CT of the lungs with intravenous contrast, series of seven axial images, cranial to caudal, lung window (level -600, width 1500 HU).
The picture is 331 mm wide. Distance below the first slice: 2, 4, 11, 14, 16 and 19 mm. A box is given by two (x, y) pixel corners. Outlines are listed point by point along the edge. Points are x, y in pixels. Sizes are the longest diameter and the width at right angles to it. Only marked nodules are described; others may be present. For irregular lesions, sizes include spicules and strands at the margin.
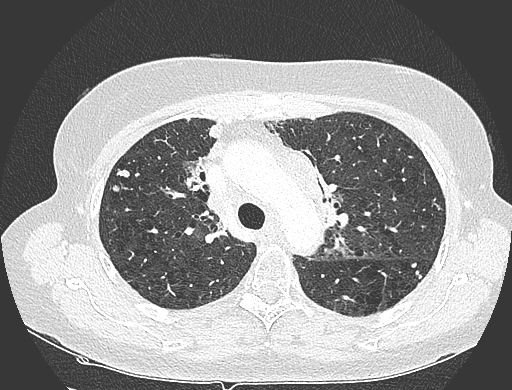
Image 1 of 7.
At least six nodules are seen on this slice. (1) Nodule, 0.5 x 0.5 cm, in the upper zone of the right lung, close to the pleura, within (113, 185)-(120, 191). (2) Nodule, 0.8 x 0.5 cm, in the right upper zone, anteriorly, within (117, 170)-(129, 177). (3) Nodule, 0.3 x 0.3 cm, in the right upper zone, anterior, abutting the pleura, at (188, 119). (4) Nodule, 1.1 x 0.9 cm, in the right upper zone, anteriorly, within (209, 124)-(223, 138). (5) Nodule, 0.5 x 0.4 cm, in the left upper lung, posterior, against the costal pleura, within (411, 263)-(417, 269). (6) 0.6 x 0.4 cm irregular nodule or cluster of touching nodules in the left upper lung, posterior, in contact with the chest wall pleura, within (415, 271)-(422, 279).
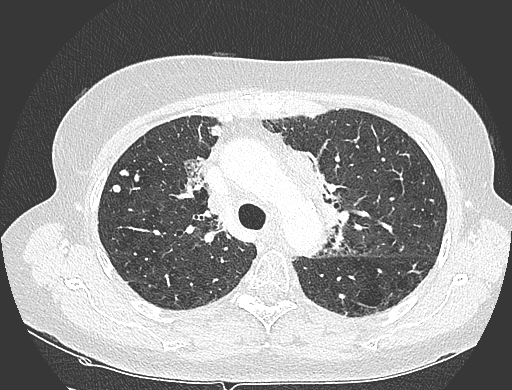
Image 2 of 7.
This slice shows four pulmonary nodules. (1) 0.6 x 0.5 cm nodule in the right upper zone, close to the pleura, within (113, 185)-(121, 192). (2) 0.6 x 0.4 cm nodule in the upper zone of the right lung, anteriorly, within (120, 170)-(128, 176). (3) Nodule, 0.6 x 0.4 cm, in the right upper zone, at (137, 178). (4) Nodule, 0.8 x 0.7 cm, in the right upper zone, anteriorly, within (212, 126)-(221, 136).
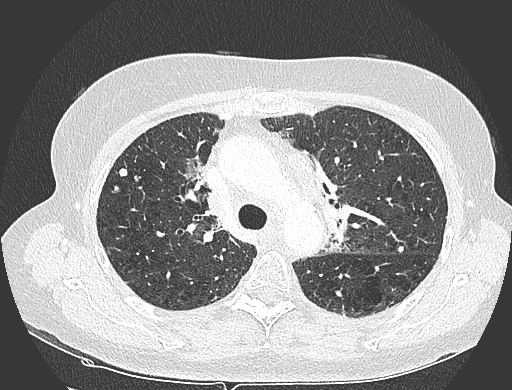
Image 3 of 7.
Four nodules are seen on this slice. (1) 0.4 x 0.3 cm nodule in the right upper zone, at (116, 188). (2) Nodule, 0.6 x 0.5 cm, in the right upper zone, anteriorly, within (120, 168)-(127, 176). (3) 0.3 x 0.3 cm nodule in the right upper lung, at (137, 180). (4) 0.6 x 0.5 cm nodule in the upper zone of the left lung, surrounded by aerated lung, within (397, 246)-(405, 253).
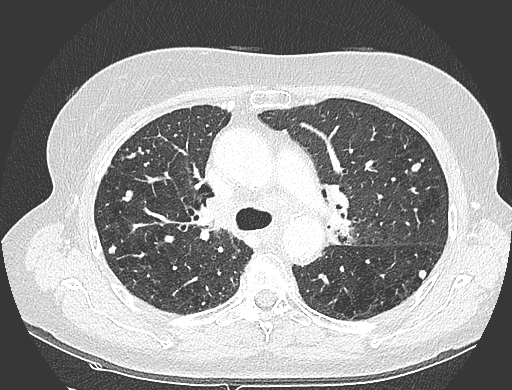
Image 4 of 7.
At least seven nodules are seen on this slice. (1) Nodule, 0.5 x 0.5 cm, in the right upper zone, within (109, 247)-(116, 254). (2) Nodule, 0.6 x 0.5 cm, in the right upper lung, surrounded by aerated lung, within (126, 190)-(133, 197). (3) Nodule, 0.6 x 0.3 cm, in the right lung, anteriorly, within (127, 153)-(135, 158). (4) 0.3 x 0.2 cm nodule in the right lung, anteriorly, at (176, 135). (5) Nodule, 0.4 x 0.3 cm, in the right upper lung, posteriorly, close to the pleura, at (203, 303). (6) Irregular nodule or cluster of touching nodules, 1.2 x 0.5 cm, in the left lung, outline (424, 158) (422, 158) (419, 163) (416, 163) (411, 167) (411, 169) (413, 171) (417, 171) (420, 168) (420, 163) (424, 162). (7) Nodule, 0.7 x 0.5 cm, in the left upper lung, posterior, against the costal pleura, within (418, 270)-(426, 279).
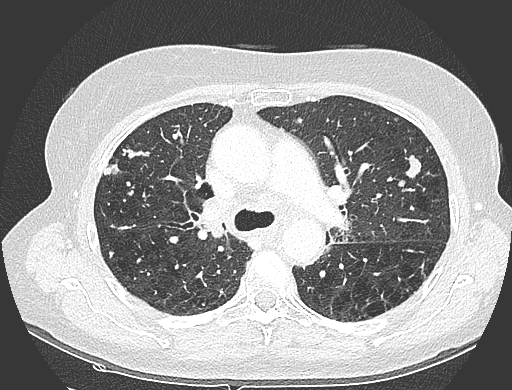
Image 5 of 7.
This slice shows at least nine nodules. (1) 1.1 x 0.7 cm solid nodule in the right lung, within (104, 164)-(119, 175). (2) Nodule, 0.6 x 0.4 cm, in the upper zone of the right lung, within (109, 251)-(115, 259). (3) 0.4 x 0.3 cm nodule in the right lung, at (129, 184). (4) Nodule, 0.6 x 0.4 cm, in the upper zone of the right lung, away from the chest wall, within (126, 189)-(134, 196). (5) Cluster of touching nodules or irregular nodule, 1.4 x 0.7 cm, in the right lung, anteriorly, peripheral, within (123, 149)-(144, 159). (6) Nodule, 0.4 x 0.3 cm, in the right lung, anterior, at (175, 136). (7) 0.5 x 0.4 cm nodule in the left lung, anteriorly, subpleural, within (297, 117)-(303, 124). (8) Nodule, 0.6 x 0.4 cm, in the left lung, within (398, 181)-(406, 186). (9) 1.6 x 1.0 cm cluster of touching nodules or irregular nodule in the left lung, within (405, 154)-(421, 178).
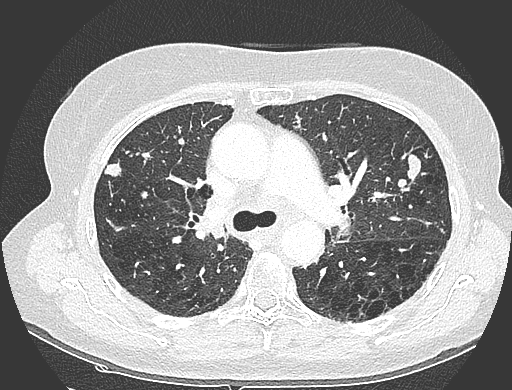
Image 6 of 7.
This slice shows five pulmonary nodules. (1) 1.2 x 1.0 cm solid nodule in the right lung, subpleural, within (105, 162)-(121, 176). (2) 0.6 x 0.5 cm nodule in the right lung, within (141, 190)-(148, 199). (3) 0.6 x 0.4 cm nodule in the right lung, anterior, surrounded by aerated lung, within (178, 137)-(184, 145). (4) Nodule, 0.6 x 0.5 cm, in the left lung, away from the chest wall, within (399, 180)-(406, 188). (5) Nodule, 1.6 x 1.0 cm, in the left lung, within (408, 155)-(421, 179).
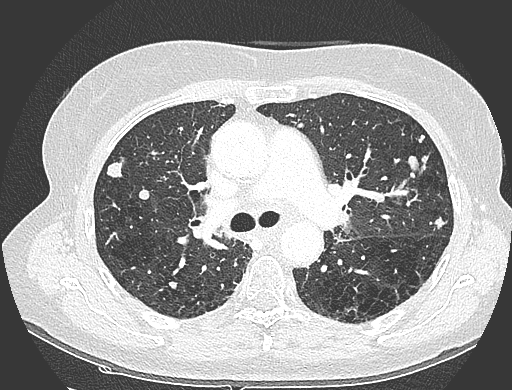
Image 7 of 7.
At least eight nodules are seen on this slice. (1) 1.2 x 1.0 cm solid nodule in the right lung, subpleural, within (107, 163)-(122, 177). (2) Nodule, 0.7 x 0.7 cm, in the right lung, surrounded by aerated lung, within (140, 190)-(149, 199). (3) 0.6 x 0.5 cm nodule in the right lung, posteriorly, surrounded by aerated lung, within (170, 282)-(177, 289). (4) Nodule, 0.4 x 0.3 cm, in the left lung, anterior, at (301, 125). (5) Nodule, 0.4 x 0.3 cm, in the left lung, at (412, 175). (6) Cluster of touching nodules or irregular nodule, 1.3 x 1.3 cm, in the left lung, within (409, 156)-(427, 171). (7) Nodule, 0.6 x 0.4 cm, in the left lung, anteriorly, within (418, 135)-(425, 142). (8) Nodule, 0.8 x 0.8 cm, in the left lung, peripheral, within (434, 217)-(446, 228).
IMPRESSION: Multiple pulmonary nodules in both lungs.